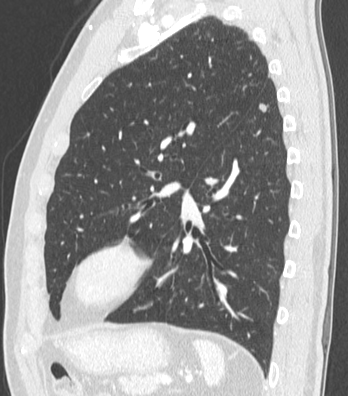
Chest CT, sagittal reformat, lung window (level -600, width 1600 HU).
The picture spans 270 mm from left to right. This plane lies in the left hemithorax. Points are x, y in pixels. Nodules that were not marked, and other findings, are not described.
- Findings: A solid lung nodule is seen in the left upper zone, posteriorly; it measures about 6 by 4 mm on this plane.
- Position: (263, 107).
- Impression: Left upper zone: solid lung nodule, 6 mm.